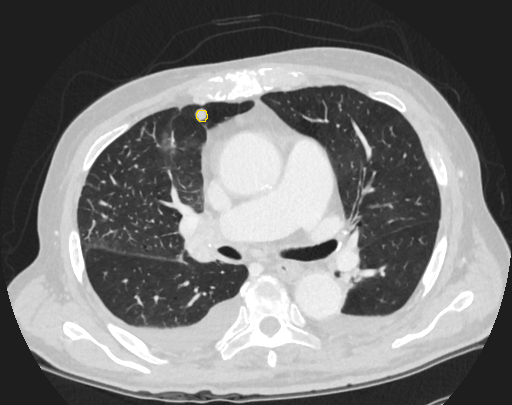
Chest CT, transverse slice, lung window (level -450, width 1500 HU).
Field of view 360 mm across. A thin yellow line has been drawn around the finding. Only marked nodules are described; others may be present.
{"findings": "There is a rounded solid nodule in the right lung, anterior, measuring about 7 mm.", "appearance": "It is of uniform soft-tissue density and hides the vessels within it."}